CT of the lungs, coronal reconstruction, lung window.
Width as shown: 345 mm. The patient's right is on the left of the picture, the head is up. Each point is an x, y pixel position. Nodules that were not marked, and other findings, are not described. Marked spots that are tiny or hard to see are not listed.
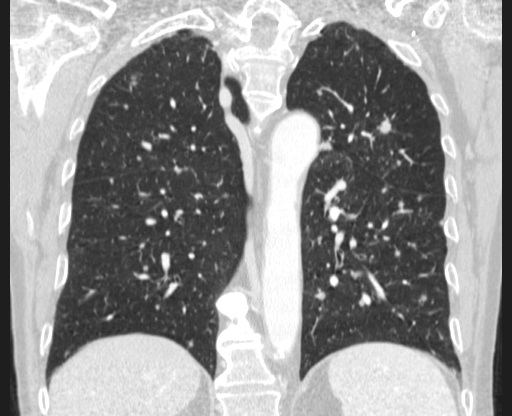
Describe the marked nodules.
At least three nodules are seen on this plane. (1) Nodule, 6 by 4 mm, in the right upper lung, at (134, 83). (2) 8 by 6 mm solid nodule in the left upper lobe, at (325, 145). (3) 4 mm nodule in the lower zone of the left lung, at (424, 298).